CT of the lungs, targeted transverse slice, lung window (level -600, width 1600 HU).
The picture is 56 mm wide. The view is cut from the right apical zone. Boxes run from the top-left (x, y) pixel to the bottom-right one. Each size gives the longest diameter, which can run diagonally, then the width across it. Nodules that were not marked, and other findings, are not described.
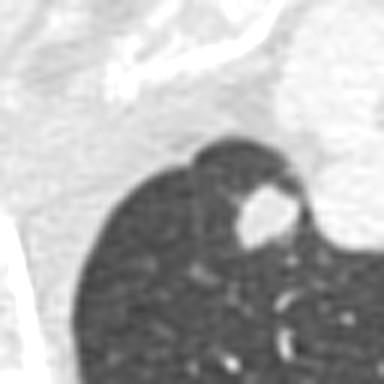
- Findings: A solid lung nodule is seen in the right apical lung; it measures about 0.8 x 0.6 cm on this slice.
- Position: It lies within (246, 198) to (299, 248).